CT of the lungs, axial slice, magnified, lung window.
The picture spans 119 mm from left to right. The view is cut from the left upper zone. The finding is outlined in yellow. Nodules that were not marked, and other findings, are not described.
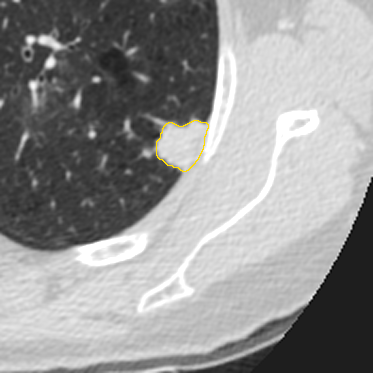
This slice shows a solid nodule of about 18 x 15 mm in the upper zone of the left lung.